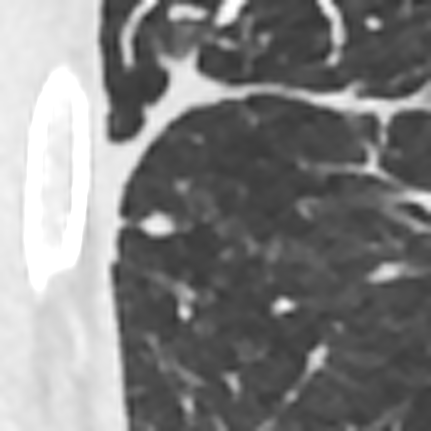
CT of the chest, magnified axial image, lung window settings.
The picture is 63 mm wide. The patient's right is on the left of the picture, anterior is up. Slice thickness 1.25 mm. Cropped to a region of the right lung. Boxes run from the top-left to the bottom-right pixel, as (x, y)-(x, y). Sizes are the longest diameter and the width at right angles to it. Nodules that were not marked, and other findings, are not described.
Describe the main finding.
A nodule is seen in the right lung; it measures about 3 mm on this slice.
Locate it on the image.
Its bounding box is (149, 218)-(171, 236).